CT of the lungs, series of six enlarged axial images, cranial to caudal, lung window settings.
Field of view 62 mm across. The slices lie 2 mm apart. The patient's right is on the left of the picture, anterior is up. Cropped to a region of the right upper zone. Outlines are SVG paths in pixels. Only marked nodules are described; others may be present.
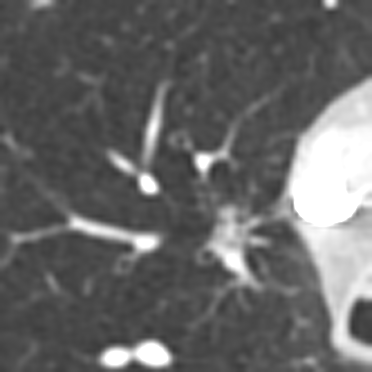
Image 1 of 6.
There is a solid nodule in the upper zone of the right lung, measuring about 8 by 6 mm. This slice passes near its upper edge. Outline: M233 206L221 211L211 231V248L217 254L243 250L250 234Z.
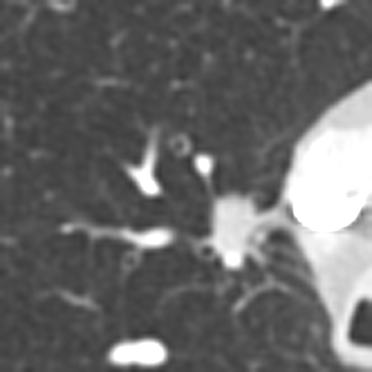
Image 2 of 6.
It measures about 10 by 9 mm on this slice. Its edge follows M231 193L215 205V242L222 250H247L263 217L253 198Z.
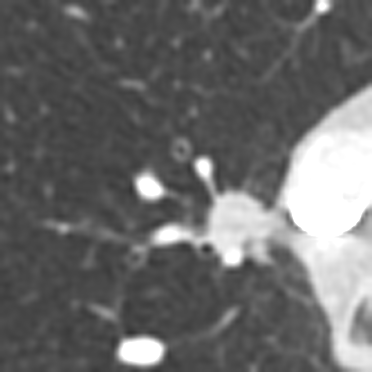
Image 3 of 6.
About 11 by 10 mm here. Its outline runs through M216 207L211 239L222 250H243L267 240L272 221L268 209L253 198L231 193Z.
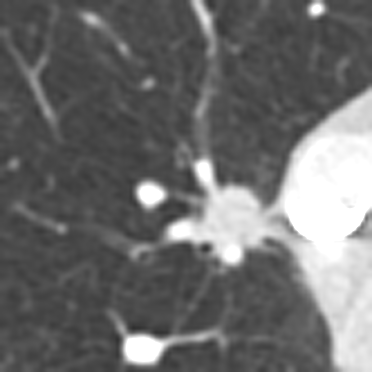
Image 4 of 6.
At this level it is about 11 by 11 mm. Outline: M237 188L212 202L206 224L213 241L252 250L268 238V209L262 198Z.
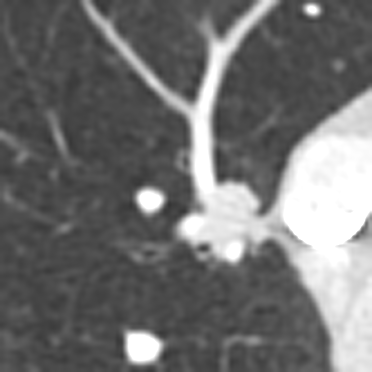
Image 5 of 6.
At this level it is about 9 by 7 mm. Its edge follows M252 193L220 190L211 222L215 235L240 231L258 213Z.
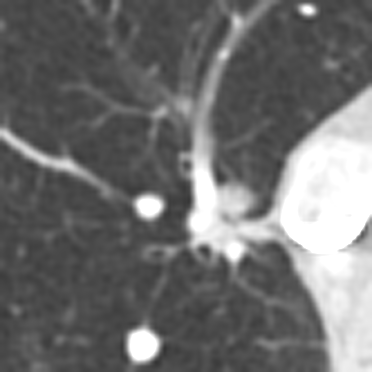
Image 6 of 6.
The nodule measures about 7 mm here. This slice passes near its lower edge. Its edge follows M220 190L217 201L226 218L241 219L259 207L258 198L239 184Z.
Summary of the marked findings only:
Solid nodule in the upper zone of the right lung. It is 11 by 11 mm at its widest and spans 13 mm craniocaudally.